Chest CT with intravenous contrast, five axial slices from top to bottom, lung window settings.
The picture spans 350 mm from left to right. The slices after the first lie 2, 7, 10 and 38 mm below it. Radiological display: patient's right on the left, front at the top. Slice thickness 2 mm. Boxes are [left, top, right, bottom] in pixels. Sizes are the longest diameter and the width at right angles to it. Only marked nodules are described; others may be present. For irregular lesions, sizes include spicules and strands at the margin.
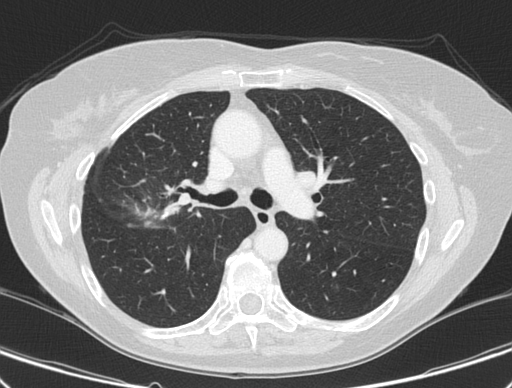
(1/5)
There are two pulmonary nodules on this slice. (1) 1.4 x 0.7 cm solid nodule in the mid zone of the right lung, within [144, 208, 156, 227]. (2) 0.8 x 0.6 cm solid lesion in the right mid lung, within [169, 206, 179, 214].
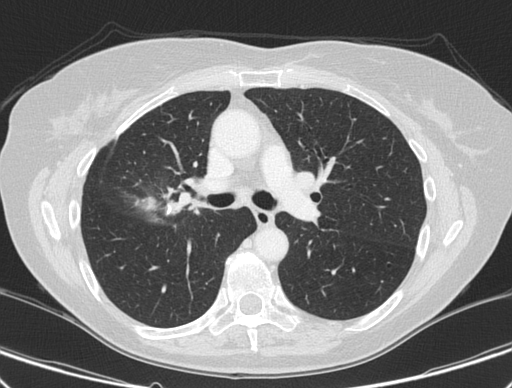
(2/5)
This slice shows two pulmonary nodules. (1) 1.9 x 1.2 cm solid nodule in the right mid zone, within [141, 197, 159, 222]. (2) 1.0 x 1.0 cm solid lesion in the right mid lung, within [171, 200, 182, 214].
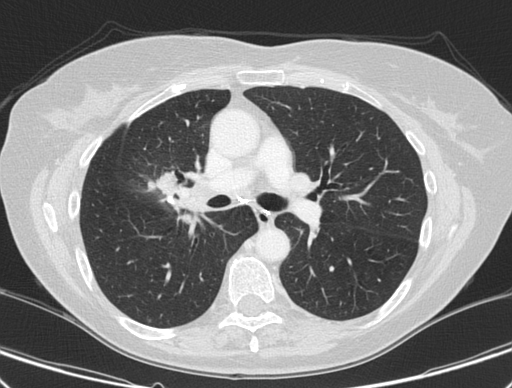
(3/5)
This slice shows two pulmonary nodules. (1) 2.1 x 1.8 cm solid nodule in the mid zone of the right lung, within [148, 170, 178, 196]. (2) 1.0 x 0.7 cm solid nodule in the right mid lung, within [180, 215, 193, 223].
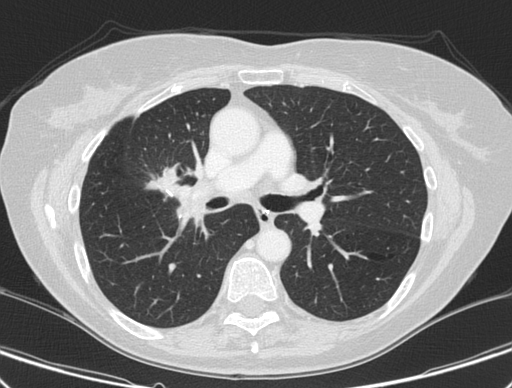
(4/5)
Solid nodule in the right mid lung, abutting the mediastinal or hilar structures, about 3.0 x 2.4 cm. It is dense throughout, with no ground-glass part. It lies within [144, 163, 189, 234].
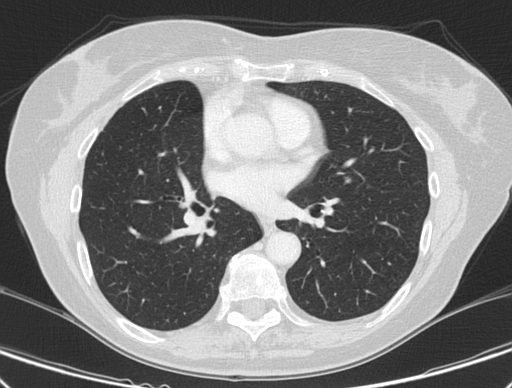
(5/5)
No marked nodule on this slice.
Summary: These slices show multiple nodules in the right lung.